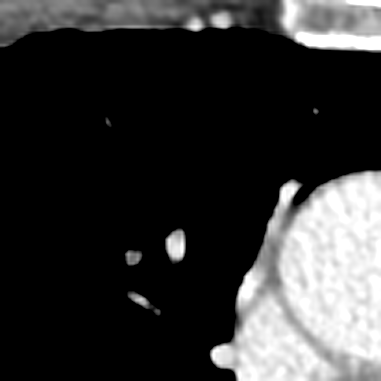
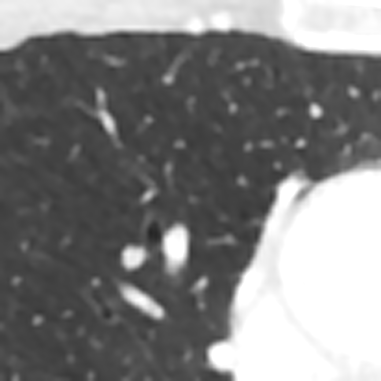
CT of the lungs, several views of one nodule.
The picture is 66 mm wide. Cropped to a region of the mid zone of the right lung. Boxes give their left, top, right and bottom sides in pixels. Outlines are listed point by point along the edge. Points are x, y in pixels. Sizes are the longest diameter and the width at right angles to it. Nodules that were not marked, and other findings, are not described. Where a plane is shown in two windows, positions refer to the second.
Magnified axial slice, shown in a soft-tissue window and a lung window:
Nodule in the right mid lung, surrounded by aerated lung, about 6 by 4 mm. Outline: (149, 248) (139, 244) (123, 256) (127, 272) (137, 273) (150, 261).
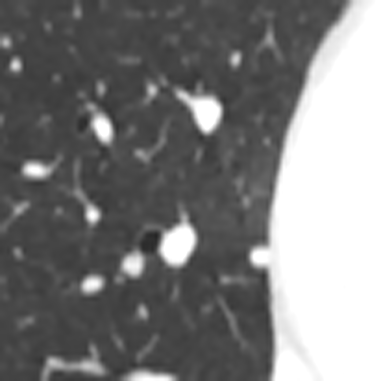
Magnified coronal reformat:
There is a nodule in the right mid zone, measuring about 4 mm. Location on the image: left=123, top=254, right=147, bottom=276.
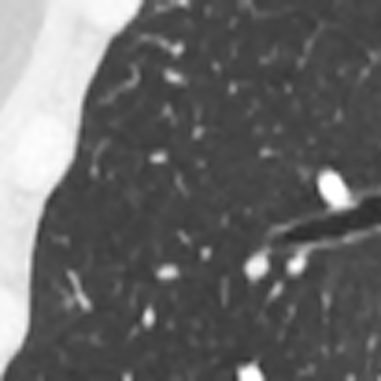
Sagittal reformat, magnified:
Nodule in the right mid zone, about 5 mm. Location on the image: left=247, top=254, right=271, bottom=276.
Summary: Nodule in the right mid lung. It is 6 by 4 mm at its widest and spans 4 mm craniocaudally.